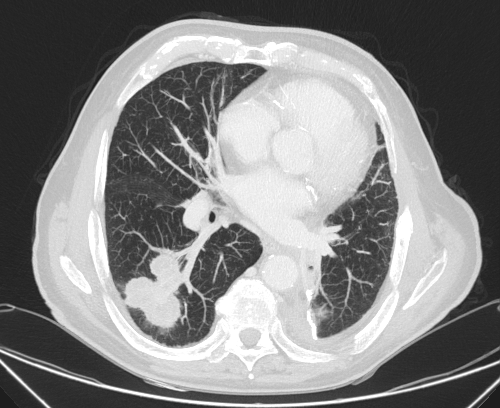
Thoracic CT with intravenous contrast, axial MIP over 10 mm, lung window (level -450, width 1500 HU).
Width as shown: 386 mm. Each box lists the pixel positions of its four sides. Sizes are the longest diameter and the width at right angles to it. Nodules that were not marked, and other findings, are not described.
- Findings: A solid mass is seen in the right mid lung, posteriorly; it measures about 6.6 x 4.8 cm on this projection.
- Position: Its bounding box is left=122, top=249, right=184, bottom=334.
- Impression: Solid mass in the right mid lung, 6.6 cm.